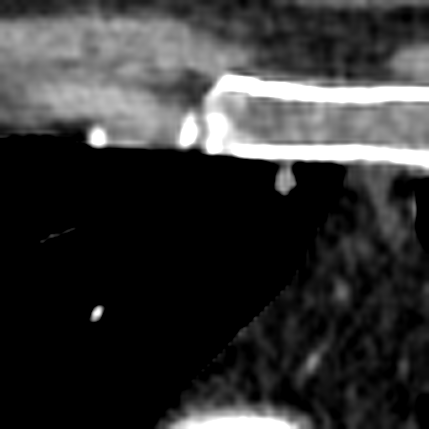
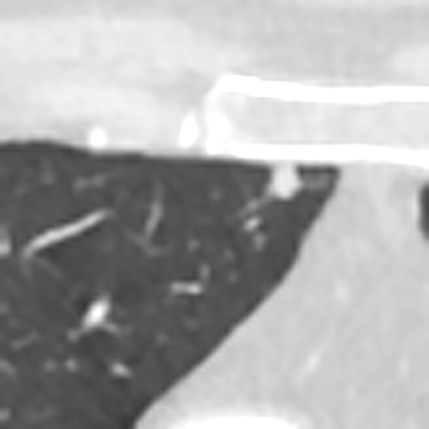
CT of the chest, targeted axial slice, shown in a soft-tissue window and a lung window.
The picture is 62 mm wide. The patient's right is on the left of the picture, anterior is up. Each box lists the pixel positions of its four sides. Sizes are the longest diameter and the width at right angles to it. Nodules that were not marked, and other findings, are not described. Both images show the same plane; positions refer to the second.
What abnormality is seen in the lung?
Solid pulmonary nodule in the lung, in contact with the chest wall pleura, about 9 x 5 mm.
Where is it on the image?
Location on the image: left=259, top=162, right=302, bottom=208.